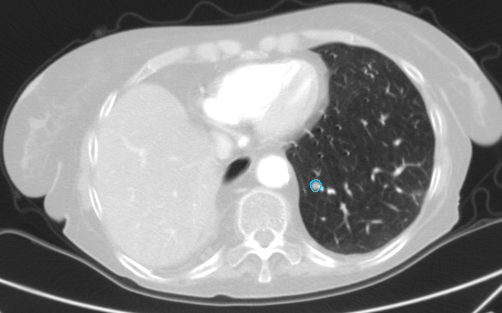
Thoracic CT with intravenous contrast, axial image, lung window (level -450, width 1500 HU).
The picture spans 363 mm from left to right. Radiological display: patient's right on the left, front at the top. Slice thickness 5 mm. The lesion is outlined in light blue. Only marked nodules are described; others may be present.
Findings: This slice shows a lesion of about 7 mm in the left lower lobe, close to the pleura. Distance to the pleura is about 9 mm.
Conclusion: Lesion in the left lower lobe, 7 mm in average diameter.